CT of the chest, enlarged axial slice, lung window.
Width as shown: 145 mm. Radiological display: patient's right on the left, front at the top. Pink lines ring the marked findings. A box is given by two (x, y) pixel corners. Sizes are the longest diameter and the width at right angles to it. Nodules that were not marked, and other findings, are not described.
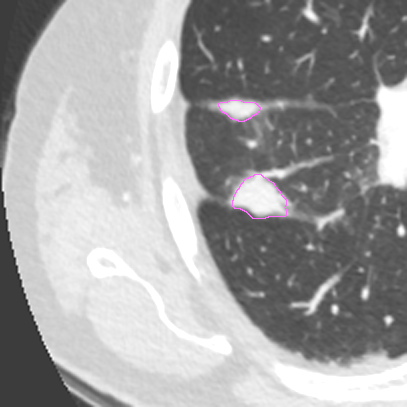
FINDINGS: There are two pulmonary nodules on this slice. (1) Solid nodule, 14 by 6 mm, peripheral, within (220, 102)-(258, 119). (2) Solid nodule, 19 by 14 mm, close to the pleura, within (234, 176)-(284, 216).
Summary: Two pulmonary nodules, the largest 19 mm on this slice.